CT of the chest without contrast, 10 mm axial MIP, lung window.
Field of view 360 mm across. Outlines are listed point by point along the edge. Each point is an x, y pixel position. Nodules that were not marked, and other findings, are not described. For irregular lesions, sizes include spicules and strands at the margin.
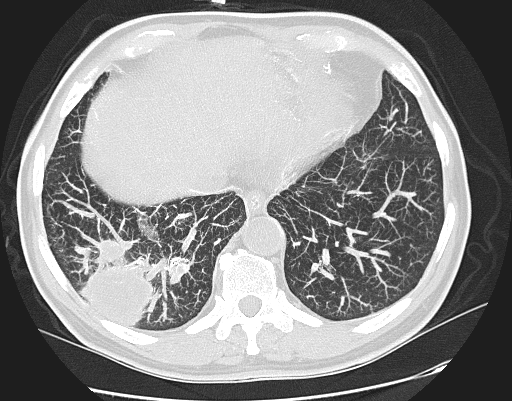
There is an irregular solid mass in the right lower lobe, posterior, measuring about 68 x 65 mm. Its edge follows (115, 235) (114, 240) (95, 243) (98, 265) (79, 294) (106, 321) (131, 327) (142, 319) (153, 297) (150, 281) (164, 274) (168, 258) (153, 266) (147, 262) (126, 266) (129, 245).